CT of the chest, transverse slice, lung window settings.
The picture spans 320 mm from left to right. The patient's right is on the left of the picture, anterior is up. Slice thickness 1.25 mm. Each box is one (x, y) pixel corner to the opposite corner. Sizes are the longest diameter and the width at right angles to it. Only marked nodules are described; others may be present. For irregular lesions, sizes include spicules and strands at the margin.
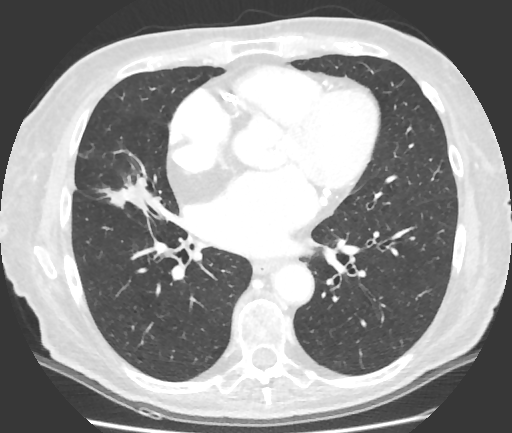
On this image: Solid mass in the right lung, away from the chest wall, about 37 by 22 mm. Its bounding box is (106, 178) to (161, 216).
Impression: 37 mm solid mass in the right lung.